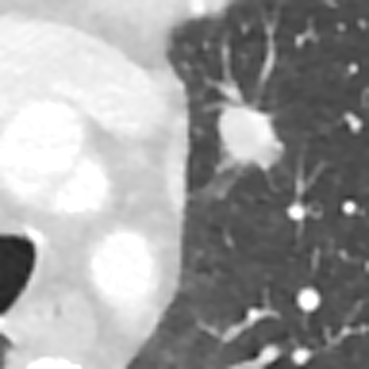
CT of the chest, series of three magnified axial images, cranial to caudal, lung window.
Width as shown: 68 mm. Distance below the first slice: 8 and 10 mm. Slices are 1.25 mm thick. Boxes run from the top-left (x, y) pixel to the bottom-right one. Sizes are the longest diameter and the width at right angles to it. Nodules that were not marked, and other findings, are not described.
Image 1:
Solid nodule in the lung, about 13 by 9 mm. It lies within (223, 108) to (283, 172).
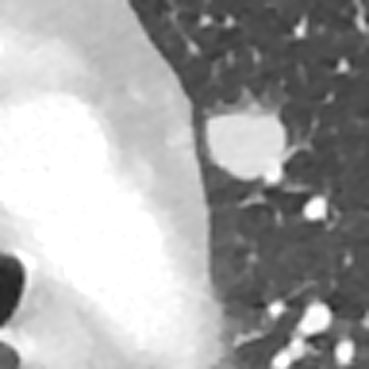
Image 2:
There is a solid nodule in the lung, measuring about 15 by 11 mm. Position: (208, 119) to (287, 176).
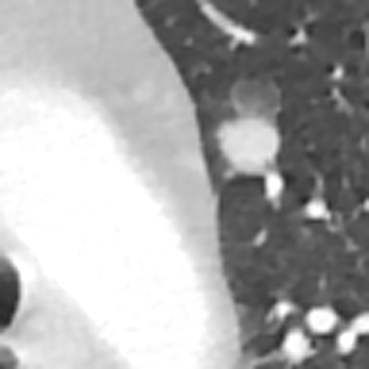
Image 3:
There is a solid nodule in the lung, measuring about 12 by 10 mm. It lies within (219, 123) to (280, 176).
Conclusion: Solid nodule in the lung, up to 15 mm on these images.